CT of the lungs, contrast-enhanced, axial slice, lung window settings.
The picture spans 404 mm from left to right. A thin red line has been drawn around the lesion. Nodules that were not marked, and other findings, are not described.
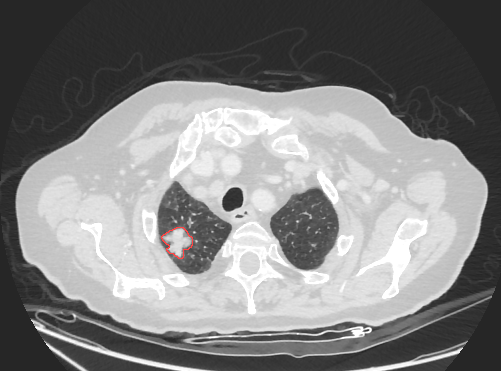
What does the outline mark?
There is a solid pulmonary nodule in the right upper lobe, peripheral, measuring about 24 by 24 mm.